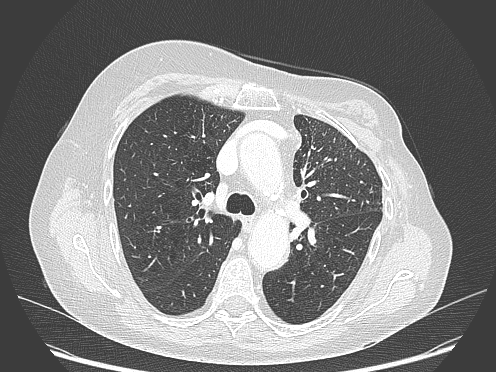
Chest CT with intravenous contrast, six axial slices from top to bottom, lung window (level -600, width 1600 HU).
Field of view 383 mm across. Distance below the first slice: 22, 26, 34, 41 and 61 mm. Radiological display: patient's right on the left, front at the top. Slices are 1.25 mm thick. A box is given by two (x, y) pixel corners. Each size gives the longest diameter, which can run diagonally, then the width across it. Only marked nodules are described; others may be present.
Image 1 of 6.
No nodule is recorded at this level.
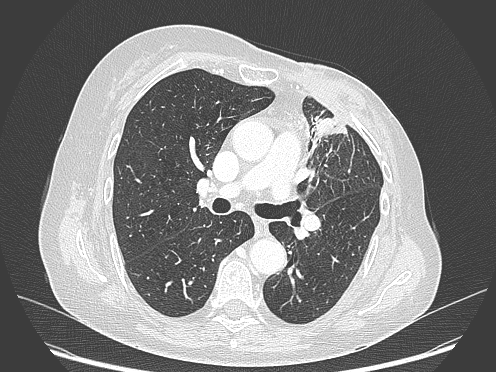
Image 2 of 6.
Solid mass in the left lung, anterior, about 24 by 19 mm. Its bounding box is (318, 116)-(347, 136).
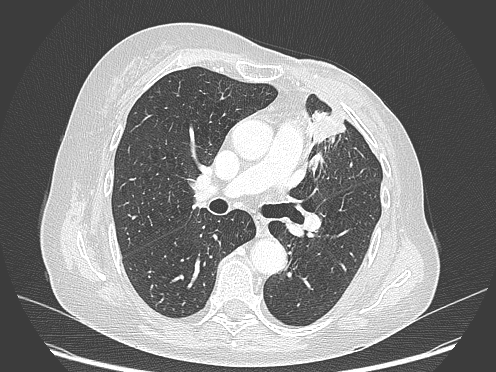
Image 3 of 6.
At this level it is about 27 by 24 mm. Its bounding box is (314, 111)-(345, 142).
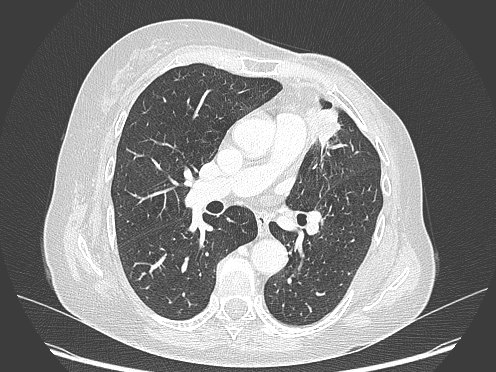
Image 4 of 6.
It measures about 30 by 19 mm on this slice. It lies within (319, 109)-(340, 146).
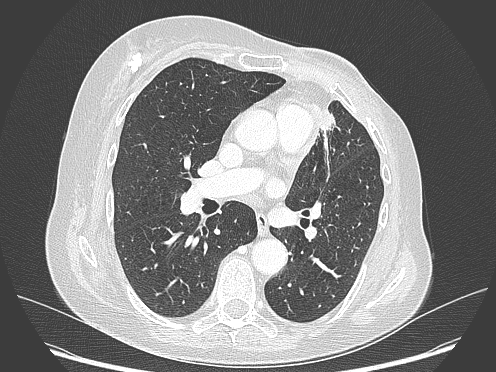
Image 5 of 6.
It measures about 17 by 10 mm on this slice. It is larger on the slices above. Location on the image: (320, 109)-(333, 130).
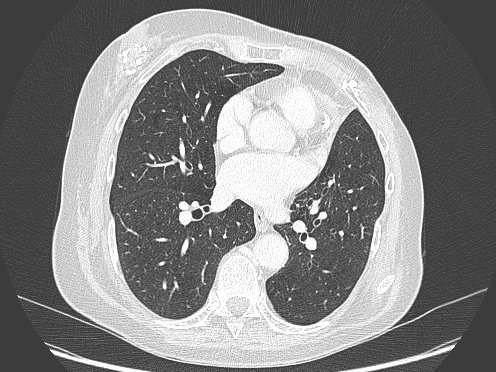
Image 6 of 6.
No marked nodule on this slice.
Impression: Solid mass in the left lung, up to 30 mm on these images.